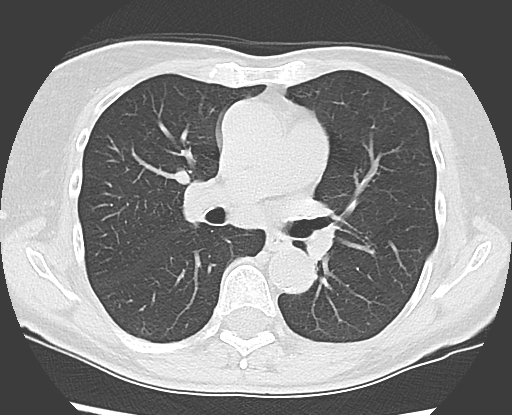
Chest CT without contrast, series of four axial images, cranial to caudal, lung window (level -600, width 1600 HU).
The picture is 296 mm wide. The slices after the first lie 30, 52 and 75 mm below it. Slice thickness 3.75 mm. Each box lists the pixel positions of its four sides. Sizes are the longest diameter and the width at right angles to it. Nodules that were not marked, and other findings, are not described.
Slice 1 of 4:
No nodule is recorded at this level.
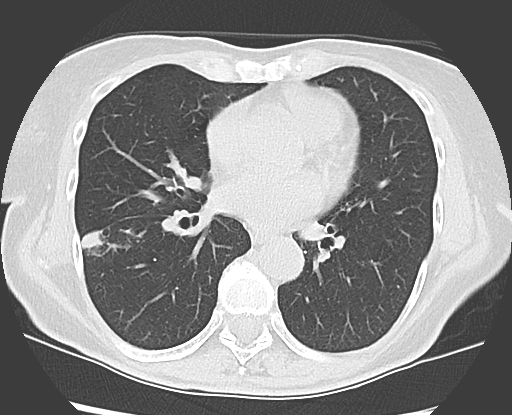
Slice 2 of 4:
A solid mass is seen in the right lower lobe; it measures about 14 x 10 mm on this slice. Its bounding box is left=82, top=231, right=102, bottom=248.
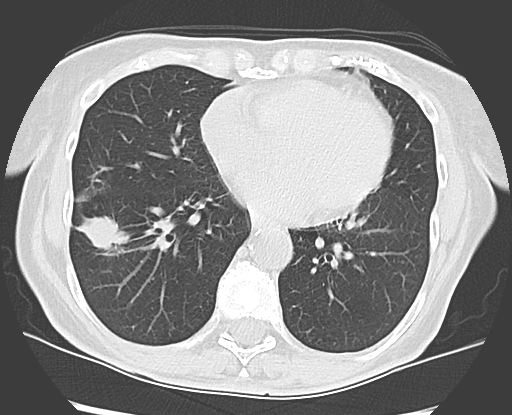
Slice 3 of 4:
About 32 x 18 mm here. It is of uniform soft-tissue density and hides the vessels within it. Position: left=76, top=218, right=129, bottom=249.
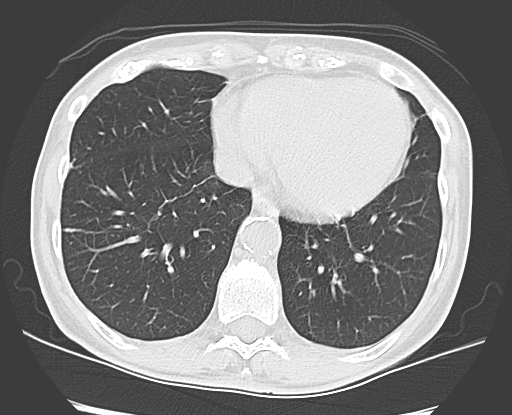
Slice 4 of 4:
No nodule is recorded at this level.
Summary: Solid mass in the right lower lobe, up to 32 mm on these images.